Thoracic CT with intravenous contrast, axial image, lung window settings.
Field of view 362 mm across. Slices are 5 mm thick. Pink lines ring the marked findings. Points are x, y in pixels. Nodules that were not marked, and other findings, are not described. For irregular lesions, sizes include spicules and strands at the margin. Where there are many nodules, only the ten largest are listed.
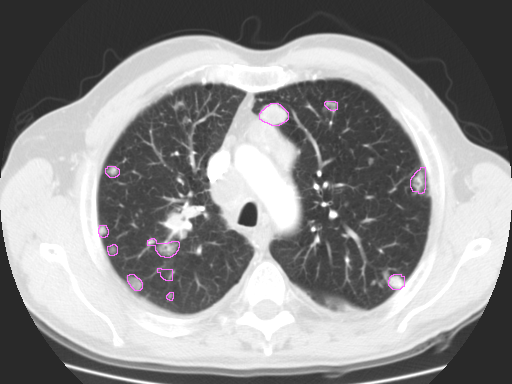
FINDINGS: This slice shows at least 11 nodules. (1) 8 mm nodule in the right upper lung, against the costal pleura, at (103, 231). (2) 9 by 7 mm nodule in the right upper lung, peripheral, at (111, 171). (3) 7 mm nodule in the right upper zone, posteriorly, at (112, 250). (4) Nodule, 12 by 7 mm, in the right upper lung, posteriorly, against the costal pleura, at (135, 283). (5) Cluster of touching nodules or irregular nodule, 22 by 12 mm, in the right upper zone, at (167, 250). (6) Nodule, 12 by 8 mm, in the right upper zone, posterior, surrounded by aerated lung, at (167, 274). (7) 20 by 15 mm nodule, anteriorly, at (274, 114). (8) 9 by 6 mm nodule in the left upper zone, anterior, at (331, 105). (9) 11 by 10 mm nodule in the left upper lung, posterior, abutting the pleura, at (396, 282). (10) 18 by 11 mm nodule in the left upper lung, against the costal pleura, at (418, 182).
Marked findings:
Multiple pulmonary nodules in both lungs, up to 22 mm here.